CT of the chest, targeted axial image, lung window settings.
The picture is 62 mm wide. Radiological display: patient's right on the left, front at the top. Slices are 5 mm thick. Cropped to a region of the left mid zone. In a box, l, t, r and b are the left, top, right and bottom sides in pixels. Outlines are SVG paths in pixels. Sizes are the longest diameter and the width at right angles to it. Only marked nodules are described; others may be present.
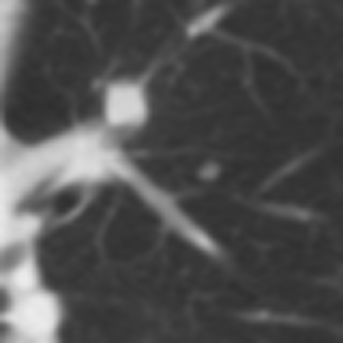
Two nodules are seen on this slice. (1) 1.0 x 0.7 cm solid pulmonary nodule in the left mid zone, surrounded by aerated lung, outline M113 82L100 99L103 117L116 128L142 127L140 100L126 82Z. (2) Pulmonary nodule, 0.4 x 0.4 cm, in the left lung, away from the chest wall, within l=195, t=163, r=218, b=183.